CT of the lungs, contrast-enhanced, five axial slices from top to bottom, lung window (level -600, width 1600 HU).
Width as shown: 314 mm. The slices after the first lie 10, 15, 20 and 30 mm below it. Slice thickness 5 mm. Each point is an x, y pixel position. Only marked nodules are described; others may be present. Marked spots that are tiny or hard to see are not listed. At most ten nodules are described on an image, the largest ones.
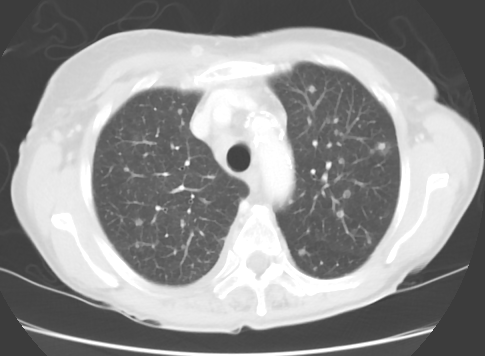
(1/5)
This slice shows many nodules. (1) Nodule, 5 mm, in the right upper lung, away from the chest wall, at (126, 169). (2) 6 mm nodule in the right upper zone, at (139, 222). (3) Nodule, 6 x 4 mm, in the upper zone of the right lung, surrounded by aerated lung, at (182, 224). (4) 7 x 5 mm nodule in the left upper lung, posterior, at (301, 253). (5) 6 x 4 mm nodule in the left upper zone, anterior, at (311, 88). (6) Nodule, 5 mm, in the left upper lung, anteriorly, away from the chest wall, at (335, 121). (7) Nodule, 6 x 4 mm, in the upper zone of the left lung, surrounded by aerated lung, at (337, 132). (8) 6 mm nodule in the left upper lung, away from the chest wall, at (341, 214). (9) 7 x 5 mm nodule in the left upper lung, away from the chest wall, at (348, 193). (10) Nodule, 6 mm, in the upper zone of the left lung, at (382, 147).
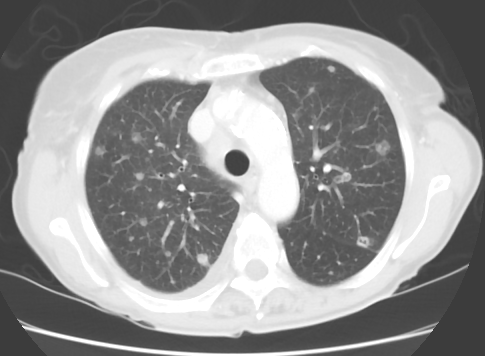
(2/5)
This slice shows many nodules. (1) Nodule, 7 mm, in the upper zone of the right lung, at (99, 150). (2) Nodule, 4 mm, in the right upper zone, posteriorly, at (131, 238). (3) 9 mm nodule in the right upper lung, anterior, surrounded by aerated lung, at (137, 137). (4) Nodule, 6 mm, in the right upper lung, away from the chest wall, at (139, 176). (5) Nodule, 8 x 6 mm, in the upper zone of the right lung, away from the chest wall, at (143, 221). (6) Nodule, 6 x 4 mm, in the right upper zone, posteriorly, surrounded by aerated lung, at (168, 254). (7) Nodule, 10 x 8 mm, in the upper zone of the right lung, posterior, at (203, 259). (8) Nodule, 5 mm, in the left upper zone, anterior, close to the pleura, at (330, 68). (9) 9 mm nodule in the left upper zone, posteriorly, at (363, 242). (10) 11 x 9 mm nodule in the left upper lung, peripheral, at (383, 147).
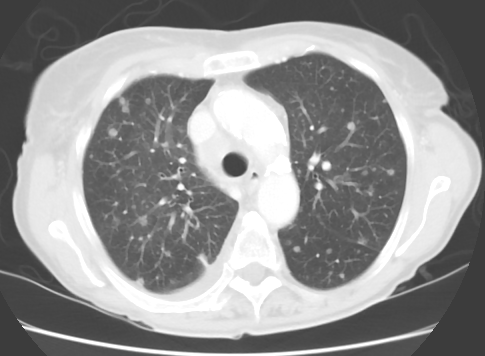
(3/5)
This slice shows many nodules. (1) 6 mm nodule in the right upper zone, anterior, peripheral, at (113, 132). (2) Nodule, 12 x 6 mm, in the upper zone of the right lung, anterior, close to the pleura, at (125, 105). (3) 6 mm nodule in the upper zone of the right lung, posterior, abutting the pleura, at (140, 281). (4) 8 mm nodule in the right upper zone, surrounded by aerated lung, at (143, 220). (5) Nodule, 6 mm, in the upper zone of the right lung, anterior, at (148, 101). (6) Nodule, 4 mm, in the left upper lung, posterior, at (288, 243). (7) Nodule, 5 mm, in the left upper zone, posterior, at (297, 248). (8) Nodule, 6 mm, in the upper zone of the left lung, away from the chest wall, at (351, 126). (9) Nodule, 5 x 3 mm, in the upper zone of the left lung, away from the chest wall, at (364, 173). (10) 5 mm nodule in the upper zone of the left lung, subpleural, at (390, 171).
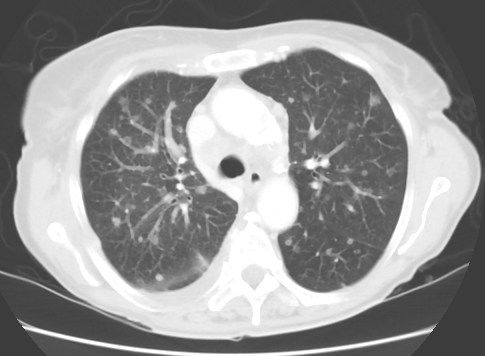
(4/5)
This slice shows many nodules. (1) 6 mm nodule in the right upper zone, at (116, 221). (2) 11 x 8 mm nodule in the upper zone of the right lung, anteriorly, peripheral, at (124, 103). (3) 6 mm nodule in the right lung, surrounded by aerated lung, at (127, 140). (4) 7 x 5 mm nodule in the right upper lung, posterior, surrounded by aerated lung, at (153, 238). (5) Nodule, 6 mm, in the upper zone of the right lung, posterior, subpleural, at (158, 277). (6) 6 mm nodule in the right upper lung, anteriorly, at (179, 129). (7) Nodule, 8 x 6 mm, in the right upper lung, at (201, 189). (8) Nodule, 6 x 4 mm, in the upper zone of the left lung, posteriorly, away from the chest wall, at (329, 251). (9) Nodule, 6 x 4 mm, in the left upper lung, away from the chest wall, at (351, 125). (10) Nodule, 8 mm, in the left lung, anteriorly, subpleural, at (374, 100).
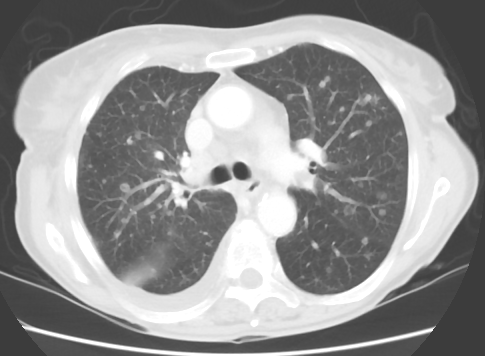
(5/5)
This slice shows many nodules. (1) Nodule, 6 x 4 mm, in the right lung, posterior, subpleural, at (117, 233). (2) Nodule, 7 mm, in the right lung, surrounded by aerated lung, at (126, 187). (3) 6 mm nodule in the right lung, surrounded by aerated lung, at (138, 134). (4) Cluster of touching nodules or irregular nodule, 8 x 6 mm, in the right lung, at (161, 212). (5) 9 x 5 mm irregular nodule or cluster of touching nodules in the left lung, anteriorly, surrounded by aerated lung, at (328, 78). (6) Nodule, 6 mm, in the left lung, posterior, at (364, 240). (7) Nodule, 6 mm, in the left lung, anteriorly, at (367, 98). (8) Nodule, 5 mm, in the left lung, away from the chest wall, at (368, 122). (9) 6 mm nodule in the left lung, at (382, 212). (10) Nodule, 6 x 4 mm, in the left lung, at (384, 195).
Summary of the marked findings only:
Multiple pulmonary nodules in both lungs.